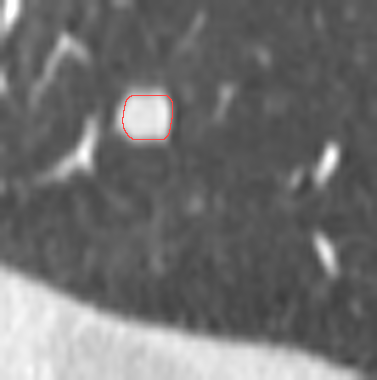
Thoracic CT, targeted sagittal reformat, lung window.
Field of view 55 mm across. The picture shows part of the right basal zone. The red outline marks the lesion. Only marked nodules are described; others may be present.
On this image: There is a round solid lung nodule in the right basal lung, measuring about 0.8 x 0.7 cm. It is of uniform soft-tissue density and hides the vessels within it.